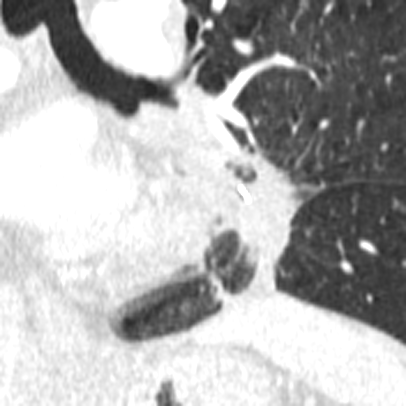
Thoracic CT, enlarged coronal reformat, lung window (level -550, width 1400 HU).
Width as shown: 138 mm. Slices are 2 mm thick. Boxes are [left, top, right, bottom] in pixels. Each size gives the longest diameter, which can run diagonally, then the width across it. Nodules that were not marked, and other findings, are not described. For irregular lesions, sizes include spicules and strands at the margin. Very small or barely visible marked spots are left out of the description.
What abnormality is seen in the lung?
There is a solid mass in the lung, measuring about 26 by 22 mm.
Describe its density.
It is of uniform soft-tissue density and hides the vessels within it.
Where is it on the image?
Position: [226, 221, 290, 281].